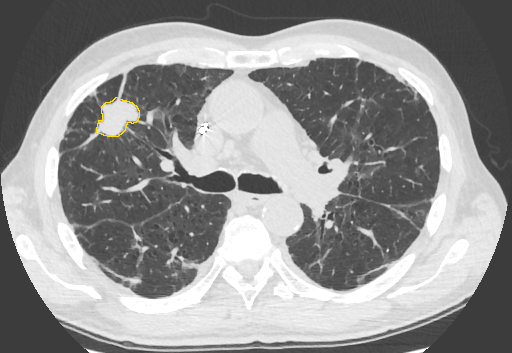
Chest CT without contrast, axial image, lung window (level -600, width 1600 HU).
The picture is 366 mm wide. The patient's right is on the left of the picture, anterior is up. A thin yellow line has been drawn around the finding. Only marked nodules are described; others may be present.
{"findings": "Solid mass in the right lung, anterior, about 33 x 24 mm.", "appearance": "It is dense throughout, with no ground-glass part."}